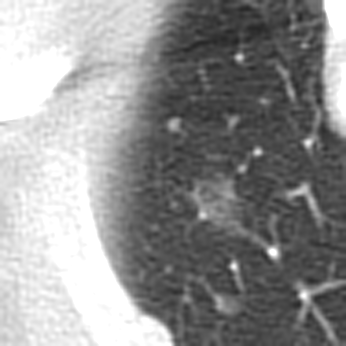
Thoracic CT, magnified transverse slice, lung window settings.
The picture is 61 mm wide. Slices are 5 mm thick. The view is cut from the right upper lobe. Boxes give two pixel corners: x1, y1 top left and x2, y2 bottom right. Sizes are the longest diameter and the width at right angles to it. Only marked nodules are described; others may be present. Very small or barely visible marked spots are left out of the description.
At least three nodules are seen on this slice. (1) 3 mm lung nodule in the right lung, peripheral, within x1=169 y1=118 x2=183 y2=131. (2) 10 by 7 mm solid lung nodule in the right upper lobe, within x1=195 y1=177 x2=235 y2=231. (3) 5 mm lung nodule in the right lung, within x1=215 y1=294 x2=242 y2=316.